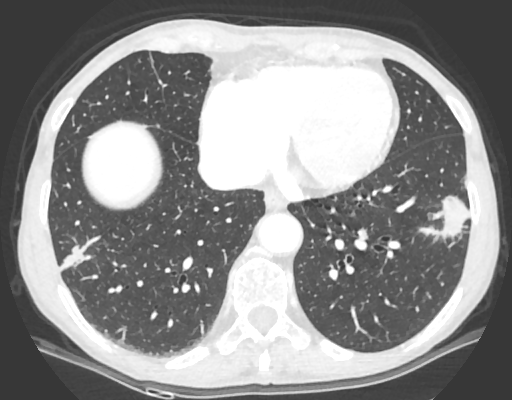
CT of the lungs with intravenous contrast, axial image, lung window.
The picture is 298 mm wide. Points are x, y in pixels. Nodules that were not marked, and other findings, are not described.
FINDINGS: This slice shows a solid nodule of about 24 x 16 mm in the left lower lung. It is of uniform soft-tissue density and hides the vessels within it. It lies at (455, 215).